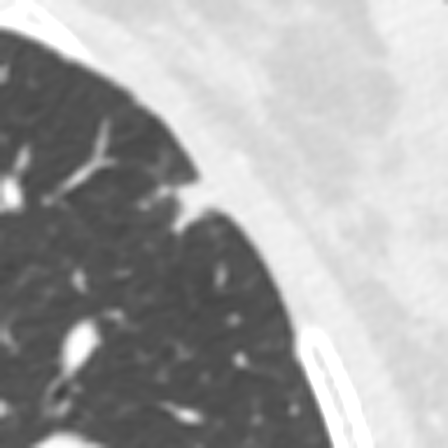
CT of the lungs, series of four enlarged axial images, cranial to caudal, lung window settings.
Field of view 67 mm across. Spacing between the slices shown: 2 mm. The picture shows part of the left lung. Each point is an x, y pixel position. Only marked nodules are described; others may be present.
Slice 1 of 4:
This slice shows a solid nodule of about 7 by 5 mm in the left lung. It is larger on the slices below. Location on the image: (195, 199).
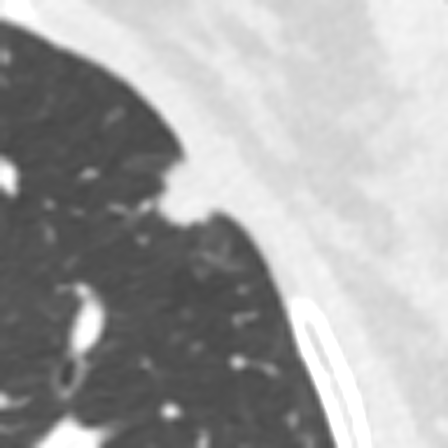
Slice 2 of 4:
There is a solid nodule in the left lung, abutting the pleura, measuring about 11 by 9 mm. It is dense throughout, with no ground-glass part.
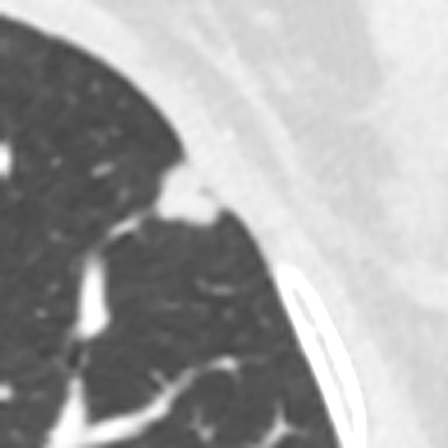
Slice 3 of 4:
A solid nodule is seen in the left lung, in contact with the chest wall pleura; it measures about 10 by 8 mm on this slice.
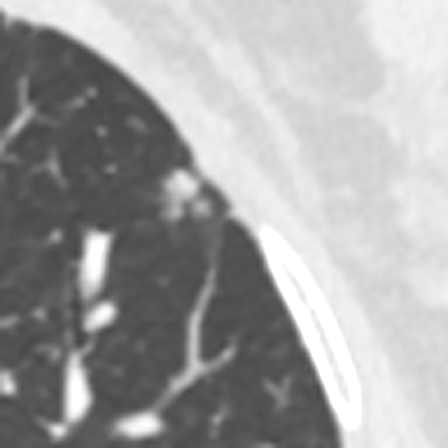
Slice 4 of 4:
Solid nodule in the left lung, about 5 mm. This slice passes near its lower edge. It lies at (186, 189).
Impression: Solid nodule in the left lung, up to 11 mm on these images.